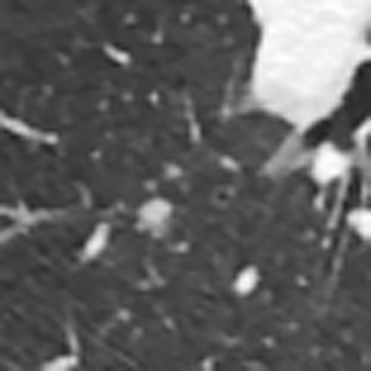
Thoracic CT, magnified transverse slice, lung window settings.
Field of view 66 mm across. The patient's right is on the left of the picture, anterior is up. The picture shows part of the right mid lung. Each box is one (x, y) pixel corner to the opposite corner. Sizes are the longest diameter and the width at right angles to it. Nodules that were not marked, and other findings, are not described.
Findings: A solid lung nodule is seen in the right mid zone; it measures about 5 mm on this slice. This slice passes near its lower edge. Its bounding box is (143, 205) to (168, 226).